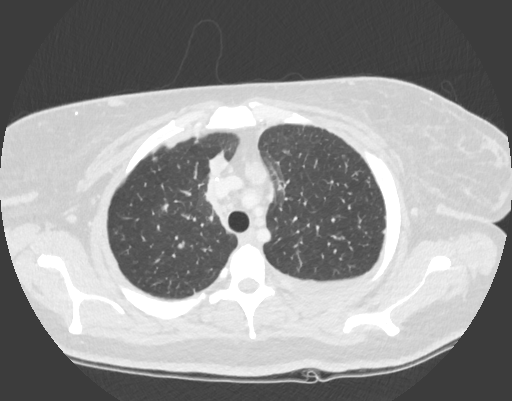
CT of the lungs, contrast-enhanced, transverse slice, lung window.
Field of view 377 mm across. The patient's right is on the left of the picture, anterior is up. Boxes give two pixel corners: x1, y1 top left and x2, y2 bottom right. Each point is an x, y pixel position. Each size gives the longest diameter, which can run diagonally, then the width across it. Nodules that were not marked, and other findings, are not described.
On this image: This slice shows four pulmonary nodules. (1) Pulmonary nodule, 5 mm, in the right apical lung, anterior, within x1=152 y1=156 x2=158 y2=161. (2) Pulmonary nodule, 7 x 4 mm, in the right apical zone, at (166, 207). (3) 8 x 4 mm pulmonary nodule in the right apical zone, within x1=178 y1=242 x2=185 y2=249. (4) Pulmonary nodule, 25 x 14 mm, in the right upper lung, anteriorly, abutting the mediastinal or hilar structures, within x1=208 y1=150 x2=229 y2=180.
Conclusion: Four pulmonary nodules in the right lung, the largest 25 mm on this slice.